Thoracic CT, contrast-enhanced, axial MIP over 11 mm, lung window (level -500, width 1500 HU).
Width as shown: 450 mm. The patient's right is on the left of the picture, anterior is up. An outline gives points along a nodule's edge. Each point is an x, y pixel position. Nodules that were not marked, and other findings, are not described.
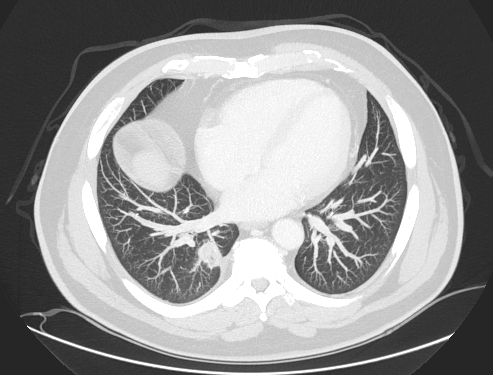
Description: This projection shows a solid pulmonary nodule of about 29 by 26 mm in the right lung, posterior. Outline: 206,241 197,250 198,251 197,252 198,265 202,262 207,266 207,268 209,268 211,270 215,267 221,268 226,258 222,255 216,243 210,240.
Conclusion: Solid pulmonary nodule in the right lung, 29 mm.